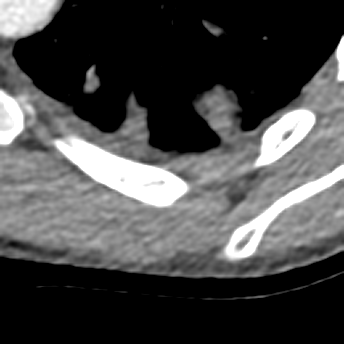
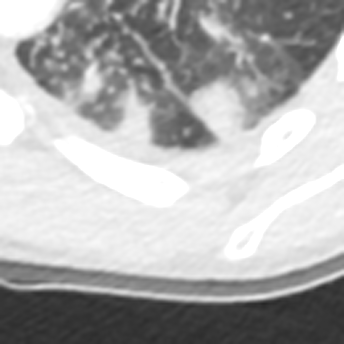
CT of the chest, several views of one lesion.
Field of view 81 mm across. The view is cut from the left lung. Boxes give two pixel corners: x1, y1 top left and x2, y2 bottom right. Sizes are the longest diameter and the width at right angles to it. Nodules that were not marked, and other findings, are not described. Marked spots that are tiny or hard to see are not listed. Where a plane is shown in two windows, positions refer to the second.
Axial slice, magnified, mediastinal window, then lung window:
Three nodules are seen on this slice. (1) Lesion, 0.8 x 0.5 cm, in the left lung, within x1=82 y1=66 x2=104 y2=100. (2) 1.5 x 1.0 cm lesion in the left lung, within x1=112 y1=90 x2=162 y2=142. (3) Lesion, 1.5 x 1.3 cm, in the left lung, within x1=188 y1=79 x2=245 y2=141.
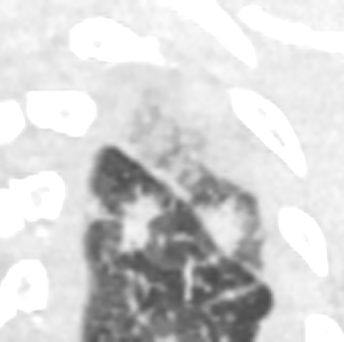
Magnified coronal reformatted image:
This plane shows at least two nodules. (1) 1.6 x 1.0 cm lesion in the left lung, within x1=120 y1=198 x2=163 y2=252. (2) 1.4 x 1.1 cm lesion in the left lung, within x1=195 y1=207 x2=246 y2=255.
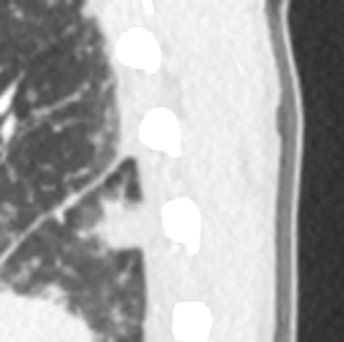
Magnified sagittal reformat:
This plane shows a lesion of about 1.4 x 1.2 cm in the left lung. It lies within x1=92 y1=198 x2=140 y2=248.
Conclusion: These slices show multiple nodules in the left lung.